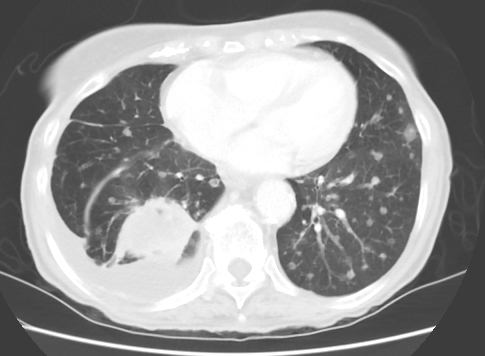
CT of the lungs, contrast-enhanced, axial image, lung window.
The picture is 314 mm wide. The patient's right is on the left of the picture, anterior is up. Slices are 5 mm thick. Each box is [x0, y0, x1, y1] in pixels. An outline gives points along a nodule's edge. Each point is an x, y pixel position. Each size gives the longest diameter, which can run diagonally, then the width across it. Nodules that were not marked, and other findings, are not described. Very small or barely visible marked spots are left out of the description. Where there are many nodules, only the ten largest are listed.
- Findings: This slice shows many lesions. (1) Nodule, 0.7 x 0.5 cm, in the basal zone of the right lung, away from the chest wall, within [123, 128, 131, 136]. (2) 6.7 x 4.9 cm solid lung mass in the right lower zone, posterior, abutting the pleura, within [113, 197, 206, 260]. (3) Nodule, 0.6 x 0.6 cm, in the right basal lung, within [210, 180, 219, 187]. (4) Nodule, 0.6 x 0.5 cm, posteriorly, within [288, 263, 295, 270]. (5) Nodule, 0.6 x 0.6 cm, in the lower zone of the left lung, posteriorly, subpleural, within [348, 270, 356, 278]. (6) Nodule, 0.6 x 0.5 cm, in the left lower lung, away from the chest wall, within [365, 219, 373, 226]. (7) Cluster of touching nodules or irregular nodule, 1.2 x 0.5 cm, in the left lower zone, surrounded by aerated lung, outline 376,175 368,188 369,191 373,189 373,186 379,182 379,179 376,177. (8) 0.8 x 0.6 cm nodule in the left lower zone, away from the chest wall, within [372, 114, 382, 125]. (9) 1.0 x 0.6 cm nodule in the left lower zone, surrounded by aerated lung, within [372, 148, 381, 162]. (10) 1.7 x 0.9 cm nodule in the lower zone of the left lung, within [404, 123, 416, 148].